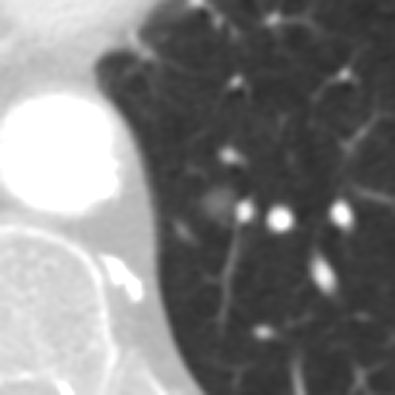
CT of the chest, targeted axial slice, lung window (level -450, width 1500 HU).
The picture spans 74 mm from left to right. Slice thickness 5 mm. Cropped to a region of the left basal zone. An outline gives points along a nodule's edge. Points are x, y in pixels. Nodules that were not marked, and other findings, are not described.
There is an ovoid lesion in the basal zone of the left lung, subpleural, measuring about 8 by 6 mm. Outline: 233,186 217,187 206,202 218,223 227,222 239,198.